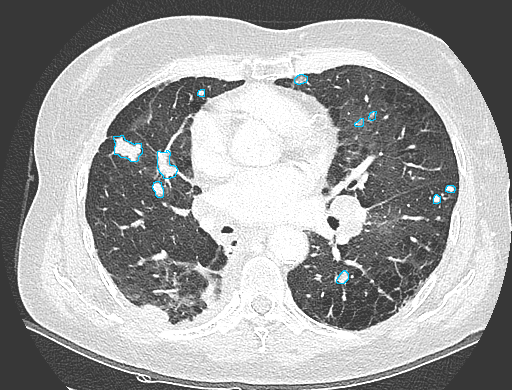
Thoracic CT, contrast-enhanced, transverse slice, lung window settings.
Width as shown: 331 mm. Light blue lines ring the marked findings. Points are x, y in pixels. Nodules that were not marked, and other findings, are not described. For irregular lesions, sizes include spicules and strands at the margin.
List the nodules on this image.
This slice shows at least ten nodules. (1) Cluster of touching nodules or irregular nodule, 2.1 x 1.6 cm, in the right lung, anterior, at (125, 149). (2) Nodule, 1.0 x 0.6 cm, in the right lung, surrounded by aerated lung, at (157, 187). (3) Irregular nodule or cluster of touching nodules, 1.8 x 1.2 cm, in the right lung, away from the chest wall, at (168, 171). (4) 0.4 x 0.4 cm nodule in the right lung, anterior, close to the pleura, at (201, 93). (5) Nodule, 0.8 x 0.5 cm, in the left lung, anteriorly, at (300, 79). (6) 0.8 x 0.6 cm nodule in the left lung, posterior, at (343, 277). (7) Nodule, 0.6 x 0.3 cm, in the left lung, anterior, at (360, 123). (8) 0.5 x 0.4 cm nodule in the left mid lung, anterior, surrounded by aerated lung, at (372, 116). (9) 0.5 x 0.4 cm nodule in the mid zone of the left lung, at (437, 199). (10) Nodule, 0.6 x 0.4 cm, in the left lung, at (450, 188).